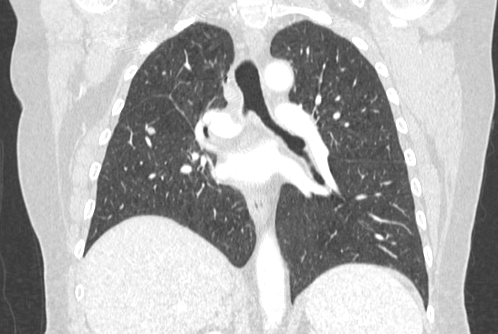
CT of the chest, contrast-enhanced, coronal reformatted image, lung window.
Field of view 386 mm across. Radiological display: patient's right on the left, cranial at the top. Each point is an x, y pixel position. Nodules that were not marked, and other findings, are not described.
- Findings: Nodule in the right mid zone, about 5 mm.
- Position: (151, 131).
- Impression: 5 mm nodule in the right mid lung.